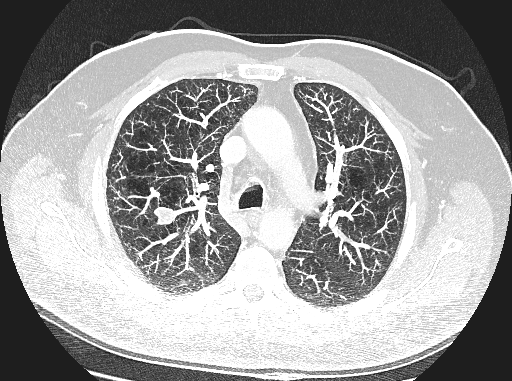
Chest CT, contrast-enhanced, 9 mm axial MIP, lung window (level -450, width 1500 HU).
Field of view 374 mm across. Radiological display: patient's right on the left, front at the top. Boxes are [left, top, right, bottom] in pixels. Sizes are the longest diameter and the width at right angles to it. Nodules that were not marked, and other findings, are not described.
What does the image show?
There is a solid lung nodule in the right upper lobe, measuring about 2.2 x 1.5 cm.
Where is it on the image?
It lies within [154, 207, 183, 225].